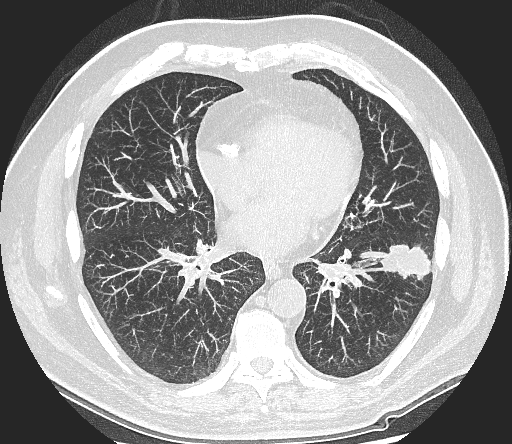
Thoracic CT, axial MIP over 9 mm, lung window (level -500, width 1500 HU).
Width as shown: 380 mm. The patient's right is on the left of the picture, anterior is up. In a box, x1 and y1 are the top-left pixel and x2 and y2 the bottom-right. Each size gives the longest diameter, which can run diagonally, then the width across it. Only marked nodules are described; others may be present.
A solid mass is seen in the left lung; it measures about 39 x 26 mm on this projection. It lies within x1=379 y1=244 x2=431 y2=280.